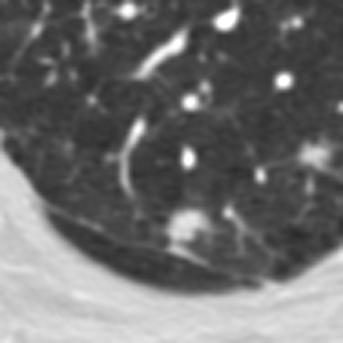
Thoracic CT, targeted axial slice, lung window (level -500, width 1500 HU).
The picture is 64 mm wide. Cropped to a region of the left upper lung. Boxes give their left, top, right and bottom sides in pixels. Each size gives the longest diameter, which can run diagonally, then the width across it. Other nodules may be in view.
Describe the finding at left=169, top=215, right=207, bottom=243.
Solid nodule in the left upper lung, subpleural, about 8 by 5 mm.